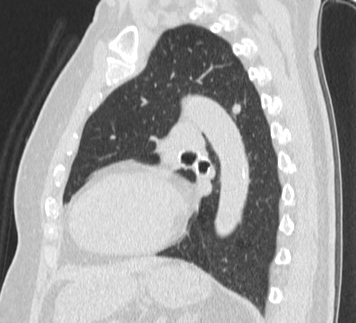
CT of the lungs, sagittal reformat, lung window (level -500, width 1500 HU).
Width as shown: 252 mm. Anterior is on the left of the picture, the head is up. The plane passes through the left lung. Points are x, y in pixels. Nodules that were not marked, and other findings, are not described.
Oval solid nodule in the upper zone of the left lung, posterior, about 0.8 x 0.6 cm. It is of uniform soft-tissue density and hides the vessels within it. Position: (237, 107).